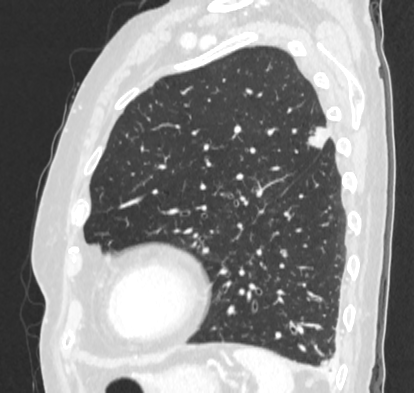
Thoracic CT, sagittal reformat, lung window.
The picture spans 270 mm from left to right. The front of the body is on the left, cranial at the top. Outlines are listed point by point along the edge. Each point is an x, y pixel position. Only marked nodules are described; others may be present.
FINDINGS: Solid nodule in the upper zone, posteriorly, about 16 by 13 mm. Its edge follows (325, 127) (317, 127) (315, 135) (309, 136) (309, 142) (311, 145) (315, 145) (317, 147) (321, 147) (324, 145) (330, 135) (330, 132).